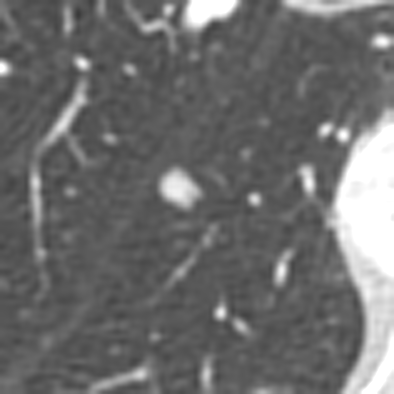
Thoracic CT, magnified axial image, lung window (level -600, width 1600 HU).
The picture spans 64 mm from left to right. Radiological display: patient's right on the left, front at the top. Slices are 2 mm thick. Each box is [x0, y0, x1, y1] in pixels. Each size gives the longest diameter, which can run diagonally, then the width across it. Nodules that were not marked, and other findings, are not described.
There is a solid nodule in the lung, surrounded by aerated lung, measuring about 7 mm. It is of uniform soft-tissue density and hides the vessels within it. Position: [165, 175, 198, 208].